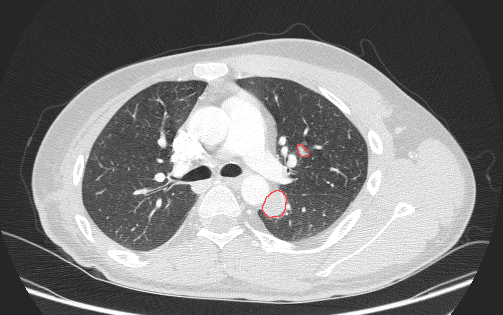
CT of the chest with intravenous contrast, axial slice, lung window settings.
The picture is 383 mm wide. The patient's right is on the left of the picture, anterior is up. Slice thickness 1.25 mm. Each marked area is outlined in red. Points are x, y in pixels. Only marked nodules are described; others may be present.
On this image: Two nodules are seen on this slice. (1) Solid nodule, 21 by 16 mm, in the left mid lung, posteriorly, against the mediastinum or hilum, at (275, 204). (2) Solid nodule, 11 by 6 mm, in the left lung, at (302, 151).
Impression: Two pulmonary nodules in the left lung, the largest 21 mm on this slice.